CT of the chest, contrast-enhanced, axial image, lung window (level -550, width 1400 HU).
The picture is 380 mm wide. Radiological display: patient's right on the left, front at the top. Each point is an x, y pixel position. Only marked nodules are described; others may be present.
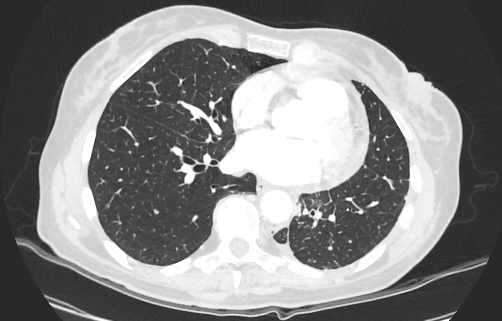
- Findings: This slice shows two pulmonary nodules. (1) 0.3 x 0.3 cm lung nodule in the right lung, posterior, at (134, 235). (2) Lung nodule, 0.4 x 0.4 cm, in the right lung, posterior, away from the chest wall, at (155, 211).
- Impression: Two pulmonary nodules in the right lung, the largest 0.4 cm on this slice.